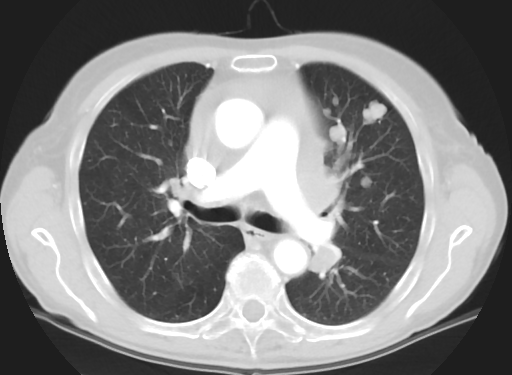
CT of the lungs, an overview slice, then enlarged views.
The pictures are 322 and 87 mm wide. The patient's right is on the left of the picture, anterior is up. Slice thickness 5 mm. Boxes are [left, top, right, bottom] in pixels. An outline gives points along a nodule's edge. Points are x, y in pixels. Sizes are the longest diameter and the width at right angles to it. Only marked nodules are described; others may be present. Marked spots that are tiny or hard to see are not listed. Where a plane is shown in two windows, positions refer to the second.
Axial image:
At least five nodules are seen on this slice. (1) 2.3 x 1.4 cm solid pulmonary nodule in the left lung, posteriorly, outline 338,250 334,247 322,247 311,258 308,264 308,269 312,269 317,272 323,272 330,268 339,257. (2) Pulmonary nodule, 0.8 x 0.5 cm, in the left lung, anteriorly, within [325, 108, 331, 119]. (3) 0.7 x 0.5 cm pulmonary nodule in the left lung, anterior, away from the chest wall, within [331, 95, 338, 105]. (4) 0.8 x 0.6 cm pulmonary nodule in the left lung, away from the chest wall, within [361, 176, 371, 187]. (5) 1.8 x 1.4 cm solid pulmonary nodule in the left lung, anteriorly, peripheral, outline 386,107 372,100 363,109 361,121 364,124 375,123 386,113.
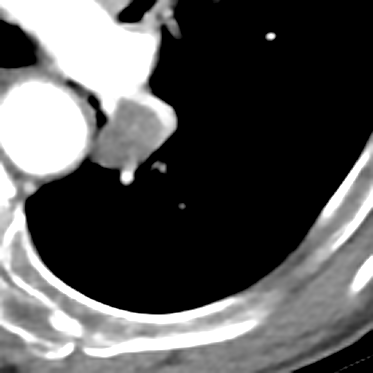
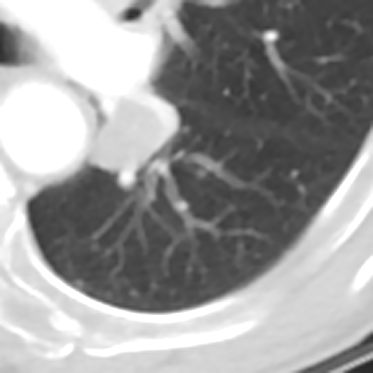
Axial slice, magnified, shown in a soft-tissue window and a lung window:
This slice shows a solid pulmonary nodule of about 2.3 x 1.4 cm in the left lung. It is of soft-tissue attenuation, about 50 HU. Outline: 171,112 159,102 127,102 97,132 89,148 89,162 114,171 135,168 157,154 173,130.
Impression: These slices show multiple nodules in the left lung.